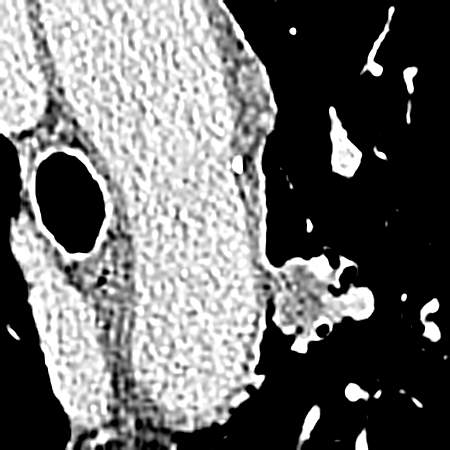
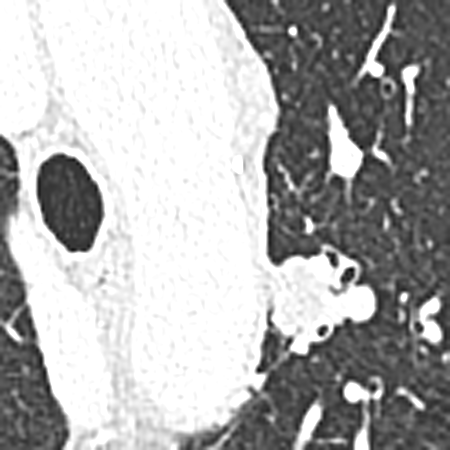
CT of the chest, enlarged transverse slice, shown in a soft-tissue window and a lung window.
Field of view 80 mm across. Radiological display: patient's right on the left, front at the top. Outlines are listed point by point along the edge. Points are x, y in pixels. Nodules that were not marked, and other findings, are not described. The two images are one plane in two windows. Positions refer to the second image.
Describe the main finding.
There is a solid nodule in the lung, against the mediastinum or hilum, measuring about 14 x 12 mm.
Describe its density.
It is dense throughout, with no ground-glass part. On the soft-tissue window it remains visible, about 110 HU.
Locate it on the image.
Outline: (294, 260) (278, 273) (271, 316) (286, 331) (309, 338) (318, 326) (342, 321) (347, 308) (332, 297) (330, 282) (305, 260).